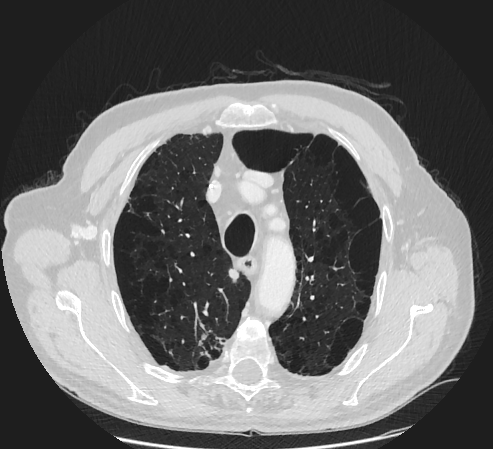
CT of the lungs with intravenous contrast, whole-chest slice followed by magnified views.
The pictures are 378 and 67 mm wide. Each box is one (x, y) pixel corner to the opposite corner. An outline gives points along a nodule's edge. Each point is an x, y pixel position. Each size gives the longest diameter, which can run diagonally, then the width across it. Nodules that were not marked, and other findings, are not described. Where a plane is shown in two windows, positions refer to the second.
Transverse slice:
At least two nodules are seen on this slice. (1) 11 x 6 mm cluster of touching nodules or irregular nodule in the right upper lung, posteriorly, within (198, 333) to (207, 346). (2) Solid nodule, 12 x 9 mm, within (228, 268) to (240, 282).
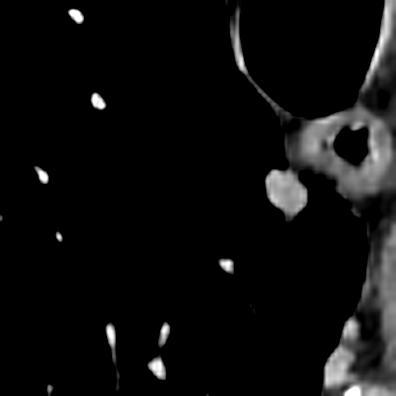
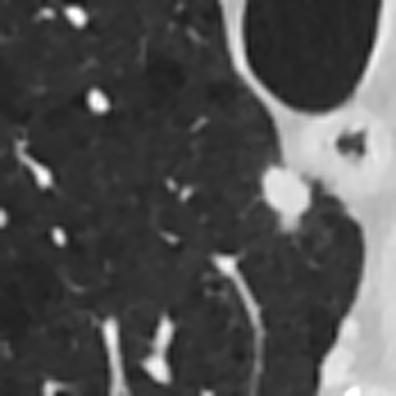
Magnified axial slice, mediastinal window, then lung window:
There is a solid nodule in the lung, measuring about 12 x 9 mm. It is dense throughout, with no ground-glass part. Its outline runs through 271,164 260,179 260,193 283,230 301,231 317,188 290,165.
Summary: These slices show multiple nodules.